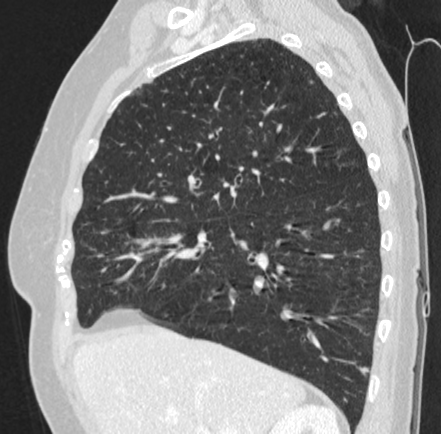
Thoracic CT, contrast-enhanced, sagittal reconstruction, lung window settings.
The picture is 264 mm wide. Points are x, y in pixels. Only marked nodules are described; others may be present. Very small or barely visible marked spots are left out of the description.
Findings: A nodule is seen in the lower lobe, posterior; it measures about 0.4 x 0.3 cm on this plane. Position: (364, 369).